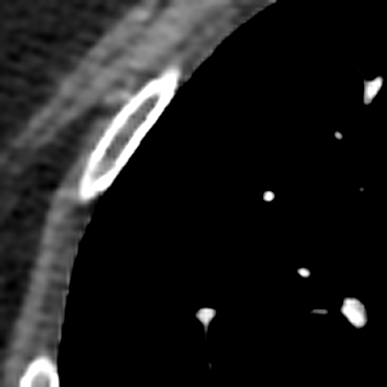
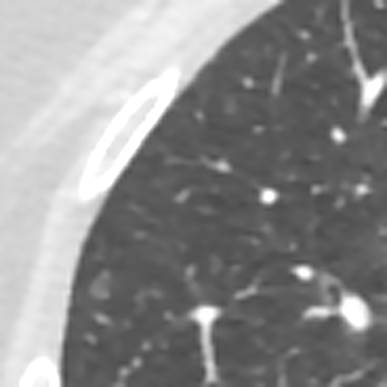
CT of the chest, several views of one nodule.
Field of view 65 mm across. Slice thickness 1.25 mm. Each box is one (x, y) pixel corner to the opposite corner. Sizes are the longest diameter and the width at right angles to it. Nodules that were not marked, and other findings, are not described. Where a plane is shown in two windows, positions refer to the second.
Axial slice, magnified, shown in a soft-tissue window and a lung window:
Nodule in the lung, peripheral, about 5 mm. It lies about 3 mm from the chest wall pleura. Its bounding box is (90, 271) to (113, 302).
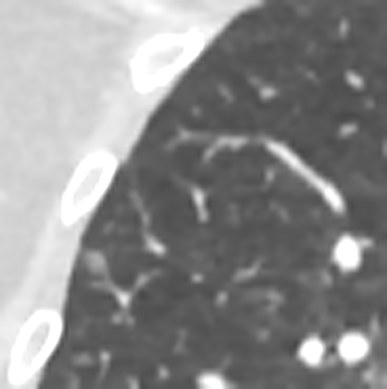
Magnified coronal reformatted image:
At this level it is about 5 mm. Position: (88, 251) to (109, 274).
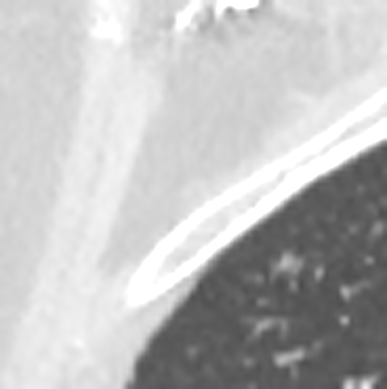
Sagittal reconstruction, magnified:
About 6 x 4 mm here. Its bounding box is (275, 251) to (305, 274).
IMPRESSION: Nodule in the lung. It measures 5 mm on its widest slice and 4 mm from top to bottom, volume about 53 mm³.